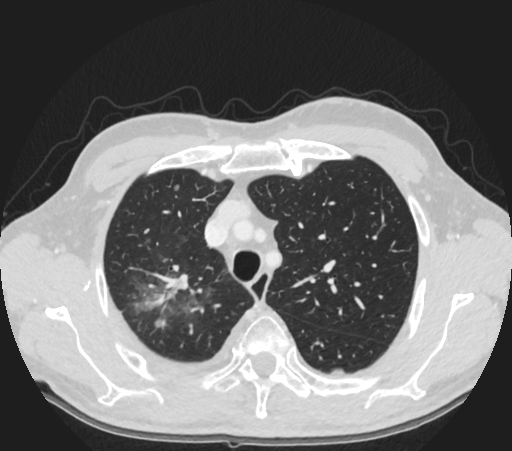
CT of the lungs, transverse slice, lung window (level -450, width 1500 HU).
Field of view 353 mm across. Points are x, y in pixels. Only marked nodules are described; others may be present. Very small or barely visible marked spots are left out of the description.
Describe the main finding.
There is a nodule in the upper zone of the right lung, anteriorly, measuring about 4 mm.
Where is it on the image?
Position: (176, 188).